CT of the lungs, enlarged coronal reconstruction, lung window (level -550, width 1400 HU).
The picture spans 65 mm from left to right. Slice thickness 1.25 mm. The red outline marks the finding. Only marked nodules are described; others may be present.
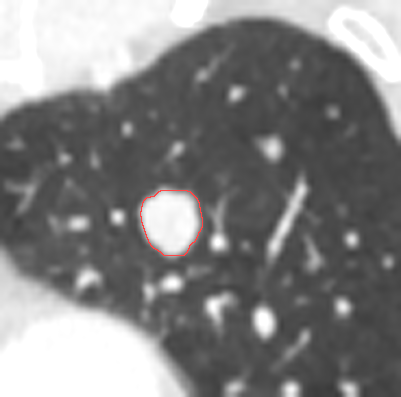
Findings: A solid nodule is seen in the lung; it measures about 10 by 10 mm on this plane. It is dense throughout, with no ground-glass part.
Impression: Solid nodule in the lung, 10 mm.